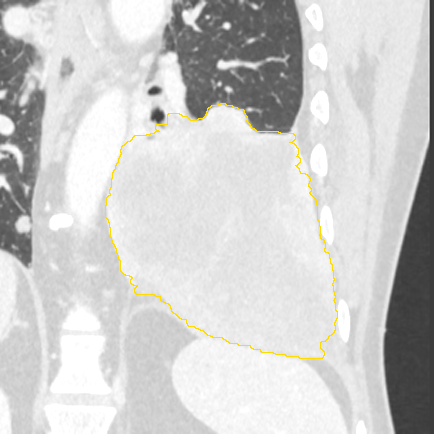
Chest CT, targeted coronal reformat, lung window.
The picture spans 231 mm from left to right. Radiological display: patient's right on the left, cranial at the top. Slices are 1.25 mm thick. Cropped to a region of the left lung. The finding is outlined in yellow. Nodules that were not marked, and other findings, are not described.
Findings: A solid mass is seen in the left lung; it measures about 153 x 118 mm on this plane. It is of uniform soft-tissue density and hides the vessels within it.
Impression: Left lung: solid mass, 153 mm.